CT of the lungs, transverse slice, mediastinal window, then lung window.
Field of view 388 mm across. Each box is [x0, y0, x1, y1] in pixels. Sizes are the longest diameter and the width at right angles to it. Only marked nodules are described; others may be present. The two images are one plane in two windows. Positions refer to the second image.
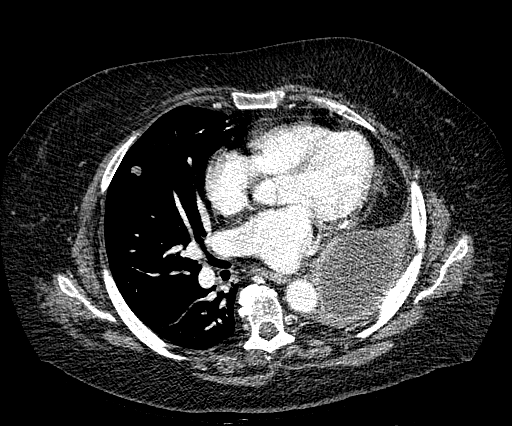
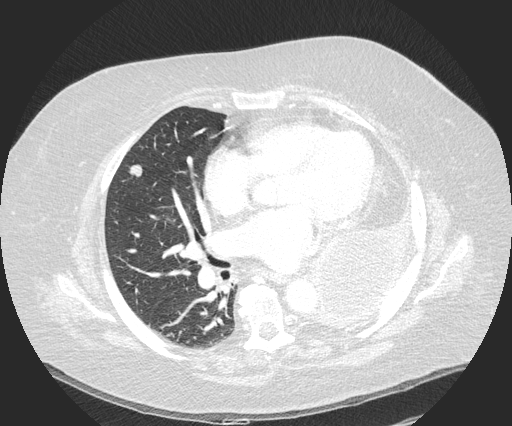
On this image: Solid lung nodule in the right lung, anterior, close to the pleura, about 1.1 x 1.0 cm. It lies about 7 mm from the chest wall pleura. Its bounding box is [130, 164, 142, 177].
Summary: 1.1 cm solid lung nodule in the right lung.